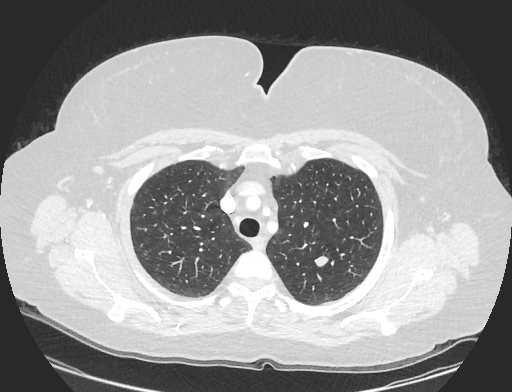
CT of the lungs with intravenous contrast, axial slice, lung window.
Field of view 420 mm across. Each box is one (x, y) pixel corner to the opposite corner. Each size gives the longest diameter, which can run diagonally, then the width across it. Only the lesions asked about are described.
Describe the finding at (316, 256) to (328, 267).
Solid nodule in the left upper lobe, surrounded by aerated lung, about 1.1 x 0.8 cm.